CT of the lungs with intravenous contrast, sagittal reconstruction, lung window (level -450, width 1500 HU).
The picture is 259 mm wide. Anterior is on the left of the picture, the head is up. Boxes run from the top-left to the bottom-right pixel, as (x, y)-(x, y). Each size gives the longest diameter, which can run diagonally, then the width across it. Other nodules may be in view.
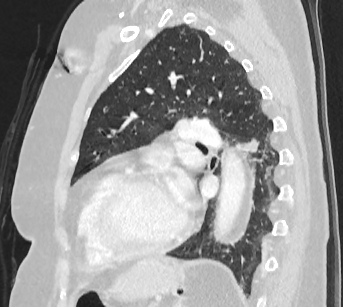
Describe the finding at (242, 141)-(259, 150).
Solid nodule in the mid lung, posteriorly, about 14 by 8 mm.